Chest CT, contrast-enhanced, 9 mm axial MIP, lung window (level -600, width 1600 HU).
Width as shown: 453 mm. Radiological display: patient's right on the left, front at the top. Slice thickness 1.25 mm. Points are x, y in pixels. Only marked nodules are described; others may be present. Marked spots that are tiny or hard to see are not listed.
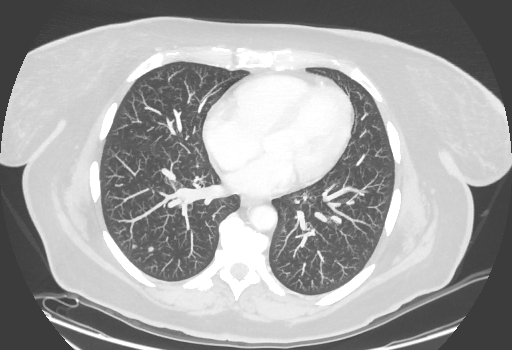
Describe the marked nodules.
At least two nodules are seen on this projection. (1) Nodule, 6 x 4 mm, in the right lung, posteriorly, at (134, 246). (2) 7 x 5 mm nodule in the right lung, posterior, at (151, 249).